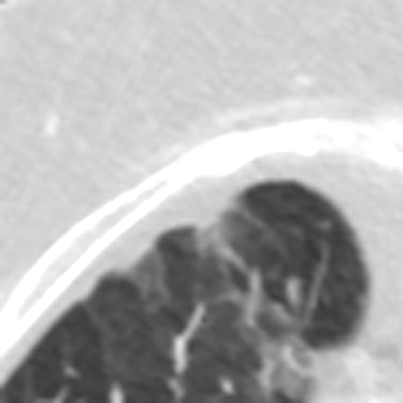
CT of the chest, magnified transverse slice, lung window (level -550, width 1400 HU).
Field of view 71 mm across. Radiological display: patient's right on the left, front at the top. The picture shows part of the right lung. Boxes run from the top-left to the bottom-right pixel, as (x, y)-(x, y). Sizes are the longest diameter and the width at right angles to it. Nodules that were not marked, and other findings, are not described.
Description: A nodule is seen in the right lung; it measures about 5 x 3 mm on this slice. Location on the image: (287, 279)-(303, 306).